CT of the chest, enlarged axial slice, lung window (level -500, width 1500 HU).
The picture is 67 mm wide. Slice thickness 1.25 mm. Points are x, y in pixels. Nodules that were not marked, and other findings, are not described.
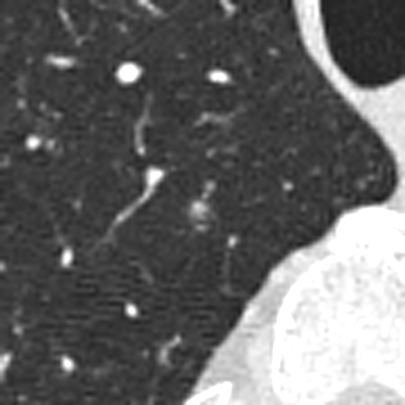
On this image: Nodule in the lung, about 0.4 x 0.3 cm. It lies at (202, 212).